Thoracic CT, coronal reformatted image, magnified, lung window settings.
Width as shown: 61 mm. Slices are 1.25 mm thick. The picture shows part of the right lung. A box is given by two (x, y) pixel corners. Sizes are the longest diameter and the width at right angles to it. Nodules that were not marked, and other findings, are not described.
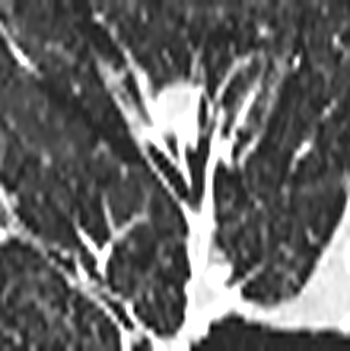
On this image: A solid lung nodule is seen in the right lung; it measures about 8 by 6 mm on this plane. It is dense throughout, with no ground-glass part. Its bounding box is (160, 86)-(199, 114).
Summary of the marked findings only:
8 mm solid lung nodule in the right lung.